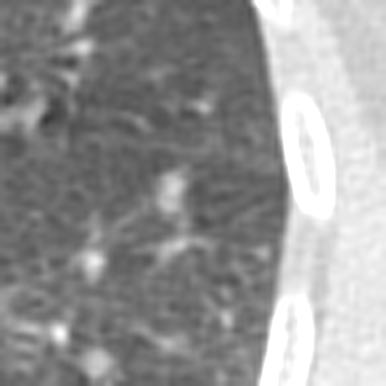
CT of the chest, series of three magnified axial images, cranial to caudal, lung window settings.
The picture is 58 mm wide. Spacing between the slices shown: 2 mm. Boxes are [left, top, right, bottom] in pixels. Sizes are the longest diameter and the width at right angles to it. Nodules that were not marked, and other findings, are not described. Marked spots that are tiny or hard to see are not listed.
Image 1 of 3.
There are two pulmonary nodules on this slice. (1) Nodule, 4 mm, surrounded by aerated lung, within [85, 354, 110, 380]. (2) 6 x 4 mm nodule, within [164, 171, 189, 210].
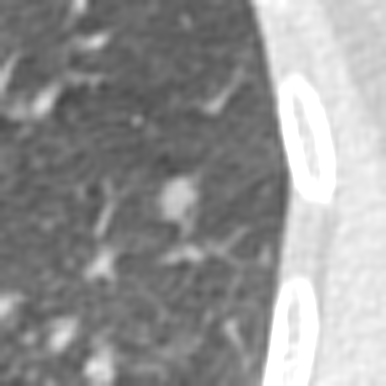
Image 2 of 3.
There is a nodule in the lung, measuring about 6 mm. Its bounding box is [164, 185, 195, 221].
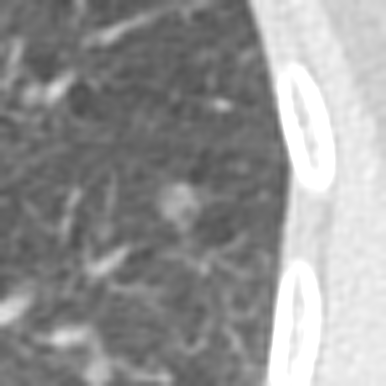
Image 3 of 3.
This slice shows a nodule of about 6 mm in the lung. It lies within [164, 185, 200, 226].
IMPRESSION: Multiple pulmonary nodules.